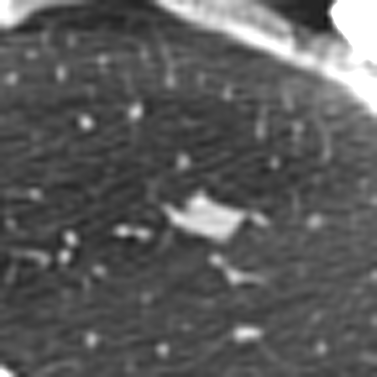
CT of the lungs, axial image, magnified, lung window settings.
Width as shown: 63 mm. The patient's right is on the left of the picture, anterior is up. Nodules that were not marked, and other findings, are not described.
On this image: Solid nodule in the lung, away from the chest wall, about 11 x 7 mm. It is of uniform soft-tissue density and hides the vessels within it.